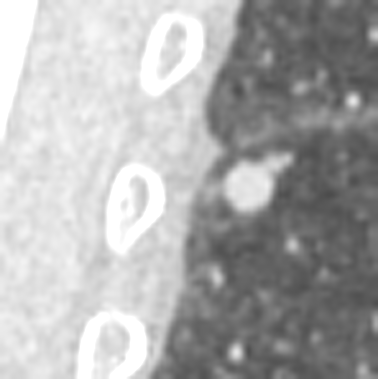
CT of the lungs, targeted coronal reformat, lung window.
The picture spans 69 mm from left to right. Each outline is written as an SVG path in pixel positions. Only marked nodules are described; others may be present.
FINDINGS: There is a solid nodule in the lung, measuring about 10 by 10 mm. It is dense throughout, with no ground-glass part. Outline: M245 159L228 175L227 192L241 212L256 213L272 203L276 174L267 165Z.
Conclusion: Solid nodule in the lung, 10 mm.